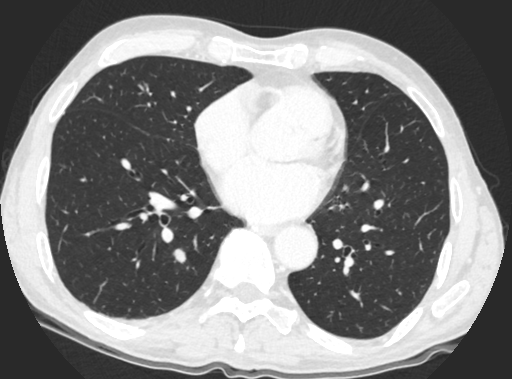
Thoracic CT, axial image, lung window.
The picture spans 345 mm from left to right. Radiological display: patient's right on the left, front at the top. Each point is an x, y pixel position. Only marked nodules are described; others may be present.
Solid pulmonary nodule in the right lung, posteriorly, about 8 x 5 mm. Location on the image: (180, 256).